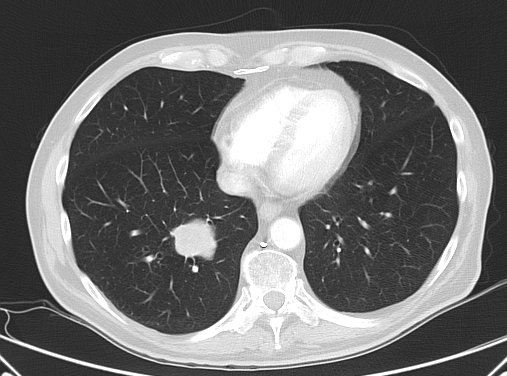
Chest CT with intravenous contrast, axial slice, lung window (level -500, width 1500 HU).
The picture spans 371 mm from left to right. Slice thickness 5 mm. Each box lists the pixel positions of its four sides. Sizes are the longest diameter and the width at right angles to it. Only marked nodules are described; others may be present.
FINDINGS: Solid mass in the right lower zone, away from the chest wall, about 38 x 33 mm. It is dense throughout, with no ground-glass part. Its bounding box is left=171, top=217, right=218, bottom=262.